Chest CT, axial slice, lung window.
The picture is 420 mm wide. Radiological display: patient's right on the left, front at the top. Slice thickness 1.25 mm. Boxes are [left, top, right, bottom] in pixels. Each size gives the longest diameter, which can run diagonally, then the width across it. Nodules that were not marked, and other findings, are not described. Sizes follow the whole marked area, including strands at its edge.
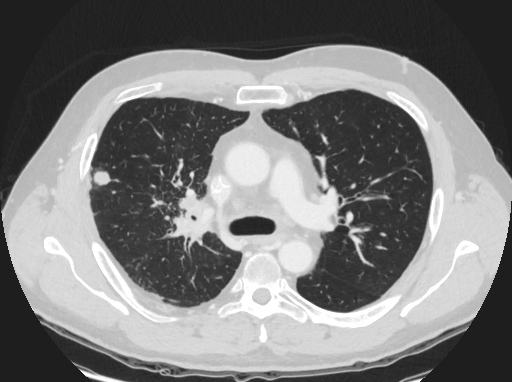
There are two pulmonary lesions on this slice. (1) 12 by 10 mm solid nodule in the right upper lobe, within [94, 173, 108, 184]. (2) 39 by 32 mm solid mass in the right lung, within [174, 194, 212, 239].